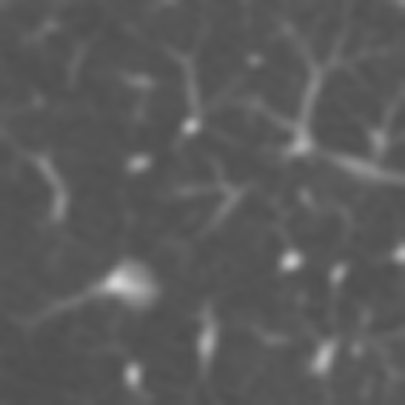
CT of the chest, enlarged axial slice, lung window (level -600, width 1600 HU).
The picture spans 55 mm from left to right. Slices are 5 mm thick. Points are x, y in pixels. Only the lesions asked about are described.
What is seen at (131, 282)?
Nodule, about 0.8 x 0.7 cm.